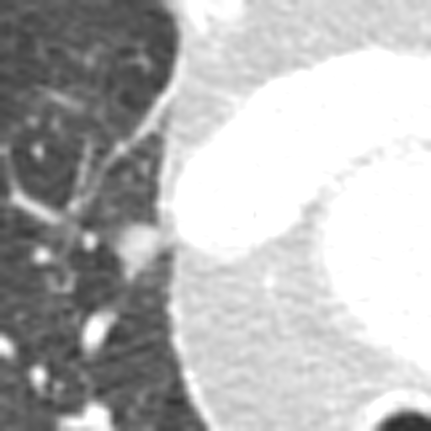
CT of the chest, five magnified axial slices from top to bottom, lung window (level -550, width 1400 HU).
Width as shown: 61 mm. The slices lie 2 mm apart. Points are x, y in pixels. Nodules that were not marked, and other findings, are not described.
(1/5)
This slice shows a solid nodule of about 7 mm in the lung. Location on the image: (141, 246).
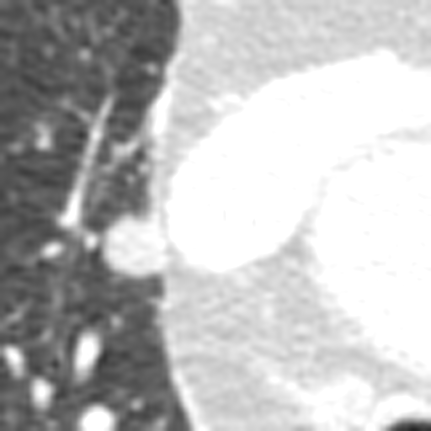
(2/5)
Round solid nodule in the lung, about 10 by 9 mm. It is of uniform soft-tissue density and hides the vessels within it.
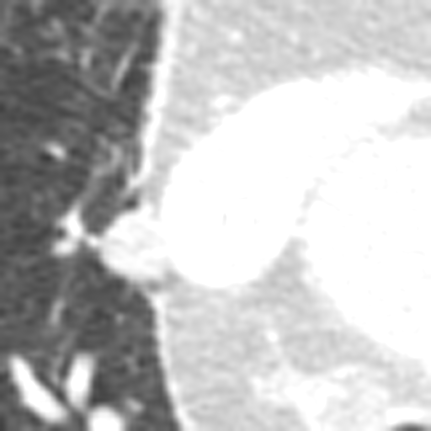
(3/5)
This slice shows a solid nodule of about 10 by 9 mm in the lung.
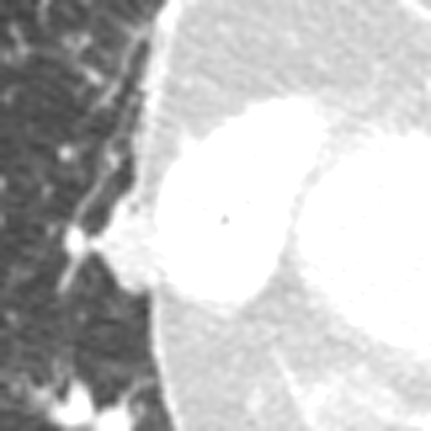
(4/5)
There is a solid nodule in the lung, measuring about 13 by 7 mm.
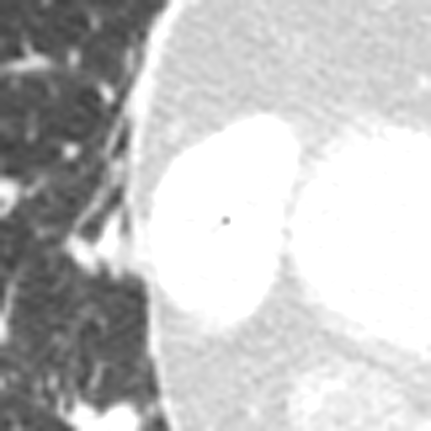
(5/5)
Solid nodule in the lung, about 5 by 3 mm. This slice passes near its lower edge. Position: (125, 256).
Impression: Solid nodule in the lung, up to 13 mm on these images.